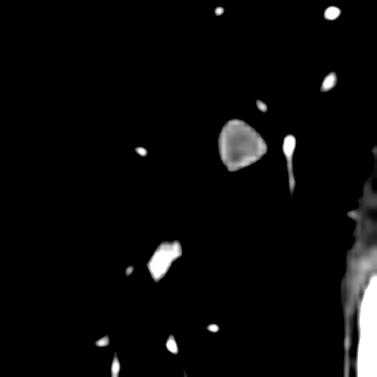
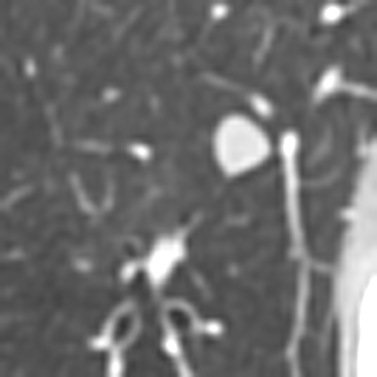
CT of the chest, several views of one nodule.
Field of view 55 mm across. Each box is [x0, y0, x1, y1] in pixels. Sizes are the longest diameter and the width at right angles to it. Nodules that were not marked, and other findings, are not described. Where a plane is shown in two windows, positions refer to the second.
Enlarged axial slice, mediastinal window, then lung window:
This slice shows a round solid nodule of about 8 mm in the lung, surrounded by aerated lung. It is of uniform soft-tissue density and hides the vessels within it. Its bounding box is [214, 124, 263, 173].
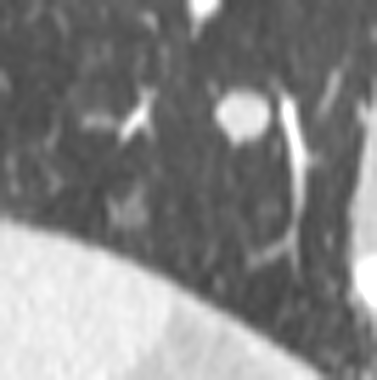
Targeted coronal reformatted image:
Solid nodule in the lung, about 7 mm. Position: [219, 97, 264, 137].
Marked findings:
Solid nodule in the lung. It is 8 mm at its widest and spans 6 mm craniocaudally.